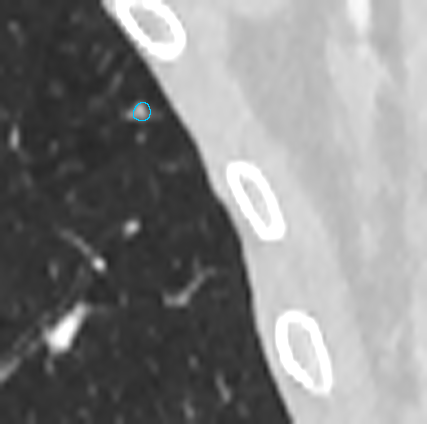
CT of the lungs, coronal reformatted image, magnified, lung window (level -450, width 1500 HU).
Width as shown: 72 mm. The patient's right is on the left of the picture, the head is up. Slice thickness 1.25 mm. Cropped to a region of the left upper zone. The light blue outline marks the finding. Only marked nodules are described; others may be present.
- Findings: This plane shows a nodule of about 3 mm in the left upper lung.